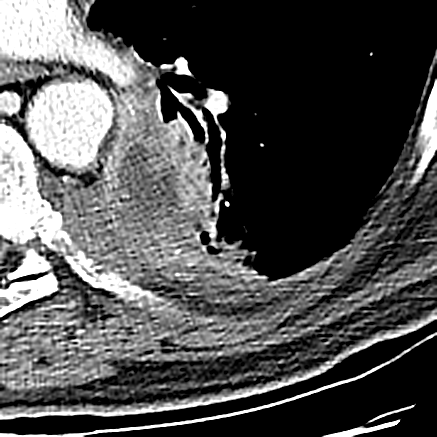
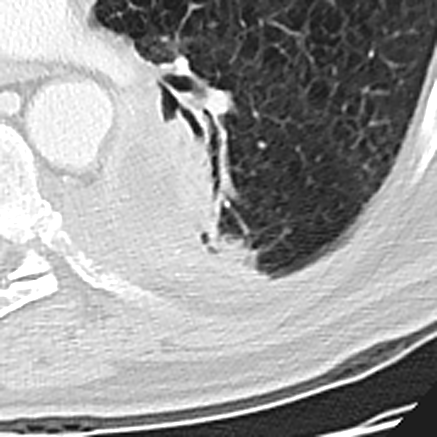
CT of the lungs, targeted transverse slice, shown in a soft-tissue window and a lung window.
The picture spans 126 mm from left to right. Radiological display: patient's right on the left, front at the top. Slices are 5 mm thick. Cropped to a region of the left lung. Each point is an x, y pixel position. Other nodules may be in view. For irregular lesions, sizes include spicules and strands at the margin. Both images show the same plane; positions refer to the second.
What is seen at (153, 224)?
Irregular solid lung mass in the left lung, about 79 by 49 mm. It is of uniform soft-tissue density and hides the vessels within it. It is of soft-tissue attenuation, about 90 HU.